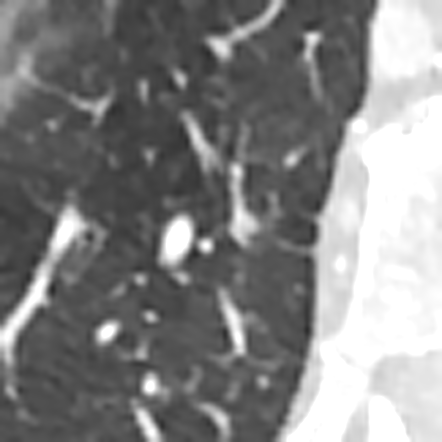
Chest CT, transverse slice, magnified, lung window (level -550, width 1400 HU).
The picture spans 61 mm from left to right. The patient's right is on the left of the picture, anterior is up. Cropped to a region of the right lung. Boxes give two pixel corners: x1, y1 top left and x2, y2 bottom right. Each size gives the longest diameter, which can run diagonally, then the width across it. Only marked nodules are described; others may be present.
This slice shows a solid lung nodule of about 5 mm in the right lung. It is larger on the slices above. Its bounding box is x1=235 y1=210 x2=261 y2=243.